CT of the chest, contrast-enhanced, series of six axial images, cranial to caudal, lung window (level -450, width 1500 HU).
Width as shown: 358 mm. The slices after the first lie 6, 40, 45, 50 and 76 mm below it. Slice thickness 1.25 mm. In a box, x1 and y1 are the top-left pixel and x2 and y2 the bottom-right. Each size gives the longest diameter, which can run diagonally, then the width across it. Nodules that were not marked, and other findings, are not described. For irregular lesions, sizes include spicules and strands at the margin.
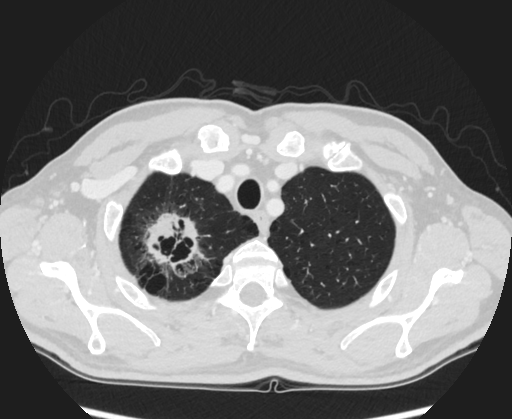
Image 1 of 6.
This slice shows a mass of about 35 x 20 mm in the apical zone of the right lung. It is larger on the slices above. Location on the image: x1=147 y1=214 x2=178 y2=262.
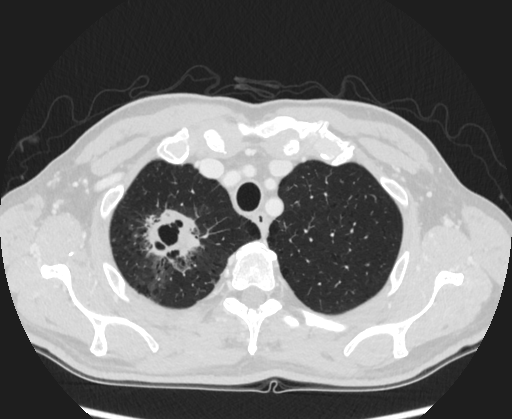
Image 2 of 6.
Cavitating mass in the apical zone of the right lung, about 37 x 34 mm. Location on the image: x1=149 y1=210 x2=198 y2=255.
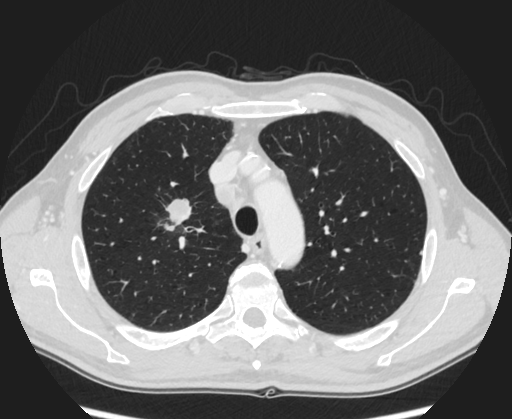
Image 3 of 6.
Solid nodule in the right upper lung, away from the chest wall, about 18 x 18 mm. It lies within x1=166 y1=200 x2=190 y2=224.
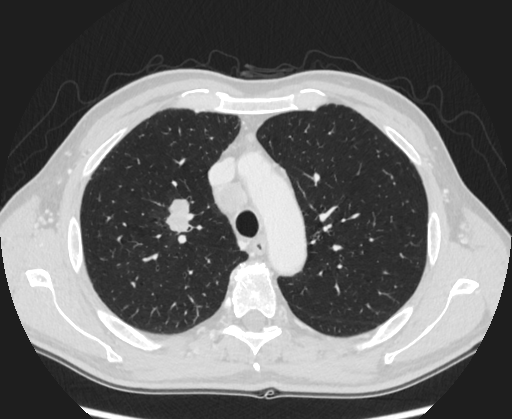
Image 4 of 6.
Solid nodule in the right upper lung, surrounded by aerated lung, about 24 x 18 mm. Position: x1=167 y1=200 x2=188 y2=232.
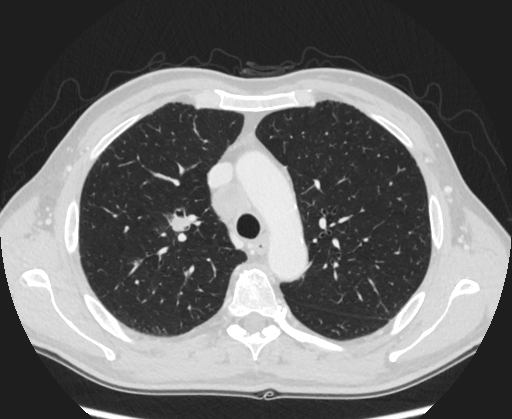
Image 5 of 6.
A solid nodule is seen in the right upper zone; it measures about 14 x 12 mm on this slice. This slice passes near its lower edge. Its bounding box is x1=171 y1=217 x2=190 y2=231.
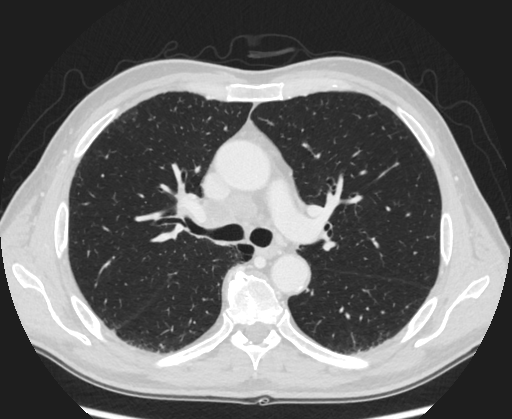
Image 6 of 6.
No nodule is recorded at this level.
Summary: These slices show two lesions in the right lung.